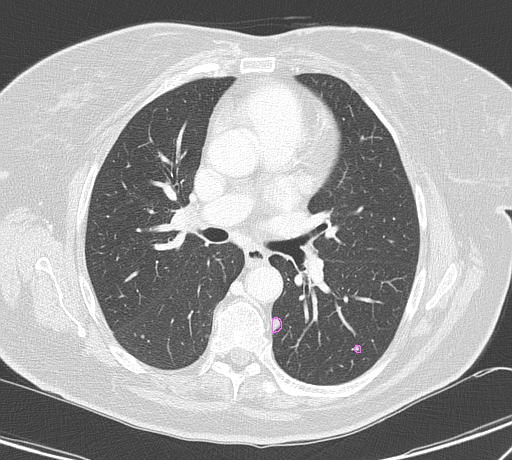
CT of the lungs with intravenous contrast, axial image, lung window (level -600, width 1600 HU).
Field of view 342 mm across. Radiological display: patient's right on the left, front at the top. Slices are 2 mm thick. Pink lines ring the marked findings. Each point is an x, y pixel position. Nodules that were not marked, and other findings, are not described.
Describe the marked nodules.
There are two pulmonary nodules on this slice. (1) 9 by 6 mm nodule in the left mid lung, posteriorly, abutting the mediastinal or hilar structures, at (276, 322). (2) Nodule, 4 mm, in the mid zone of the left lung, posteriorly, at (357, 348).